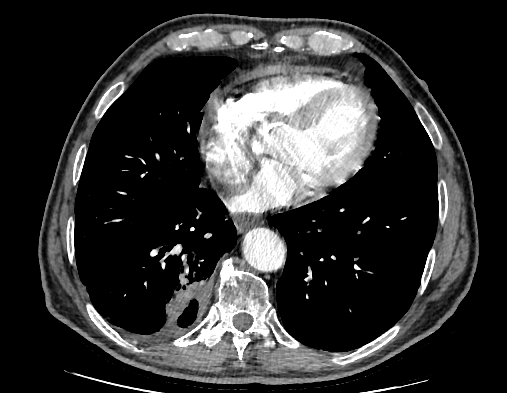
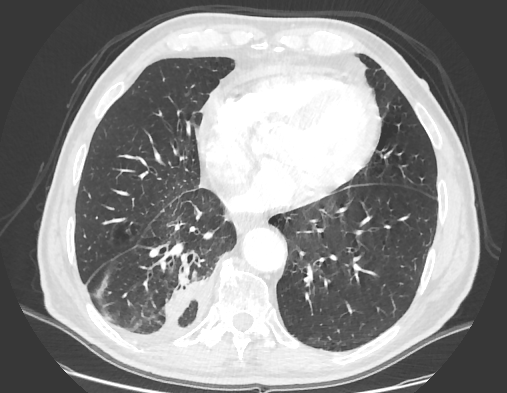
Thoracic CT, transverse slice, mediastinal window, then lung window.
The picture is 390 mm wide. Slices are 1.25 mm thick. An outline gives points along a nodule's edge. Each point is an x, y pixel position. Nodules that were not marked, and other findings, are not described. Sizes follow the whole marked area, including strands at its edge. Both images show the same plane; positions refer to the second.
This slice shows a lobulated or irregular solid lung mass of about 74 by 28 mm in the right basal zone, posteriorly. Outline: 216,269 207,280 186,286 175,295 167,305 165,322 161,330 144,337 163,340 185,333 192,328 205,312 211,297. A lung mass over 3 cm is treated as cancer until proven otherwise and usually needs PET/CT and tissue sampling.